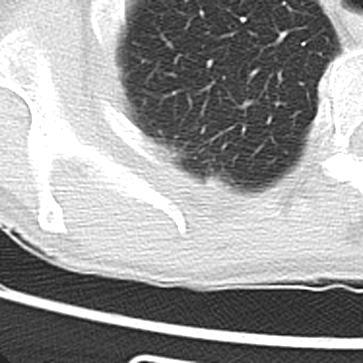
Chest CT, series of three enlarged axial images, cranial to caudal, lung window (level -500, width 1500 HU).
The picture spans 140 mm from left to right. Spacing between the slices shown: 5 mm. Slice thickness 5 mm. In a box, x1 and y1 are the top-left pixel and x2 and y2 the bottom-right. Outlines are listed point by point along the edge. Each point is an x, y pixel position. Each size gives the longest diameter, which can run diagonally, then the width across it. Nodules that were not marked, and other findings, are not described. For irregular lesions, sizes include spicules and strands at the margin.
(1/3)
This slice shows two pulmonary nodules. (1) 1.3 x 0.8 cm nodule, against the costal pleura, outline 156,145 159,154 181,168 185,160 183,148 166,144. (2) Nodule, 1.0 x 0.5 cm, in contact with the chest wall pleura, outline 206,179 206,185 216,191 230,190 228,183 220,179.
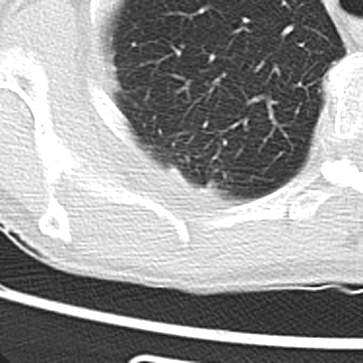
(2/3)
This slice shows two pulmonary nodules. (1) 0.7 x 0.4 cm nodule, within x1=170 y1=165 x2=185 y2=179. (2) Nodule, 0.6 x 0.5 cm, within x1=206 y1=181 x2=218 y2=191.
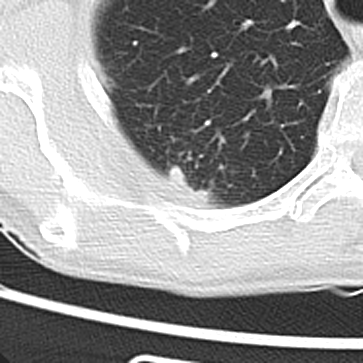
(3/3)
There is a band-like opacity in the lung, measuring about 1.9 x 0.6 cm. Outline: 171,169 169,179 201,200 208,199 208,192 194,190 179,167.
Conclusion: These slices show multiple nodules.